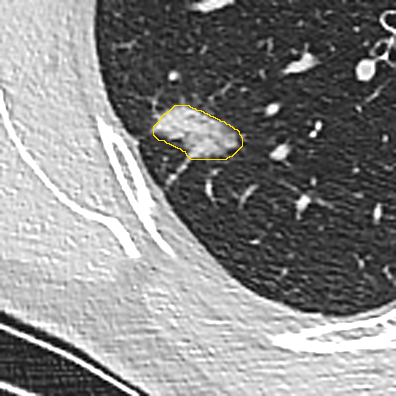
CT of the lungs, transverse slice, magnified, lung window.
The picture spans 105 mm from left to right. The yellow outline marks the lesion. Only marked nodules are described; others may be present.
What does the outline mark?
This slice shows a solid nodule of about 2.3 x 1.3 cm in the lung.